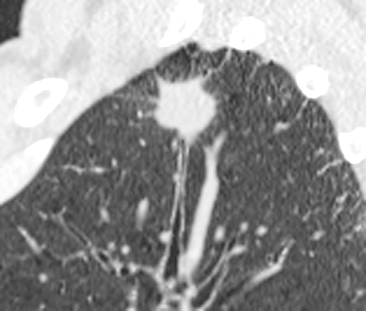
CT of the chest, targeted sagittal reformatted image, lung window (level -600, width 1500 HU).
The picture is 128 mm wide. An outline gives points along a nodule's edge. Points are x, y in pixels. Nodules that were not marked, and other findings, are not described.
This plane shows a solid nodule of about 23 x 22 mm in the lung. It is dense throughout, with no ground-glass part. Its outline runs through 203,80 160,83 154,110 157,122 164,127 176,127 181,136 198,136 206,130 214,120 217,107 216,98 207,89.